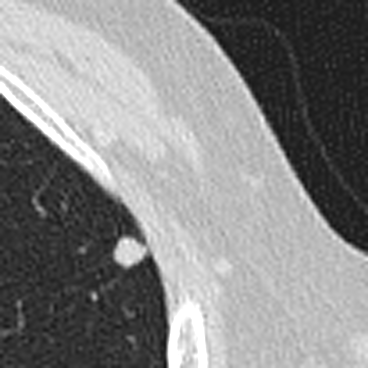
Chest CT, enlarged transverse slice, lung window (level -450, width 1500 HU).
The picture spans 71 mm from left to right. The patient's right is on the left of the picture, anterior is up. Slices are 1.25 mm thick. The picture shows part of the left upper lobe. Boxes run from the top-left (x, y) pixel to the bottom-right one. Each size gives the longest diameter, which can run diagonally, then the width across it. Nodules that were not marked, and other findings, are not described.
This slice shows a solid pulmonary nodule of about 0.7 x 0.6 cm in the left upper lobe. Location on the image: (114, 236) to (149, 263).